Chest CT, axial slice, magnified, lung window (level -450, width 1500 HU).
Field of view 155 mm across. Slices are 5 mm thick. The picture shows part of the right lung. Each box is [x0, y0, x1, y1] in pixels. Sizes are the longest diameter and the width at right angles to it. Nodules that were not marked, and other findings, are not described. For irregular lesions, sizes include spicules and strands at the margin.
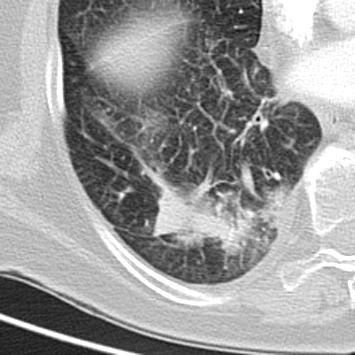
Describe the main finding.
Solid mass in the right lung, about 41 by 19 mm.
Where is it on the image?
It lies within [160, 195, 249, 249].